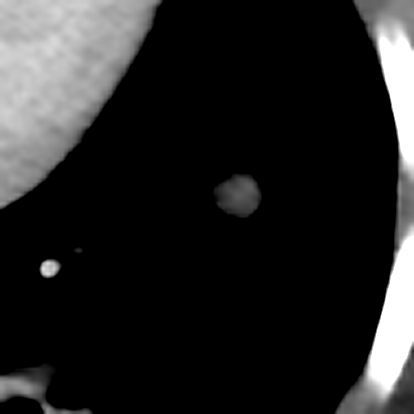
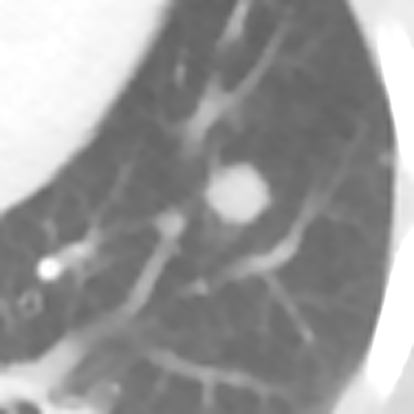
CT of the lungs, enlarged axial image, shown in a soft-tissue window and a lung window.
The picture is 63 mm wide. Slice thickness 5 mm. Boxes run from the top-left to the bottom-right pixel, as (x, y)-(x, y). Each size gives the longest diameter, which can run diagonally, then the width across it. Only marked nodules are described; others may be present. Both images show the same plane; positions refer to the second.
- Findings: Two nodules are seen on this slice. (1) Nodule, 4 mm, surrounded by aerated lung, within (159, 211)-(184, 237). (2) Solid nodule, 10 x 9 mm, away from the chest wall, within (207, 167)-(272, 224).
- Impression: Multiple pulmonary nodules, up to 10 mm here.